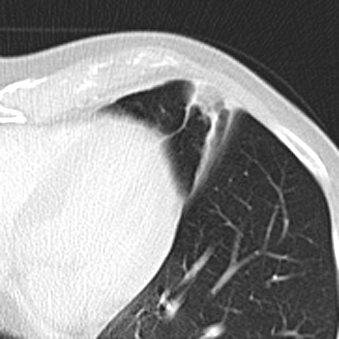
CT of the chest, enlarged axial slice, lung window settings.
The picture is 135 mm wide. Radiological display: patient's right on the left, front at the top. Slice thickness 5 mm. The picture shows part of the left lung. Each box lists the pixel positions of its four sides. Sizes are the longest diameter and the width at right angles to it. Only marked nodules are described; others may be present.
Findings: There is a lesion in the left lung, measuring about 20 x 10 mm. It lies within left=191, top=83, right=235, bottom=120.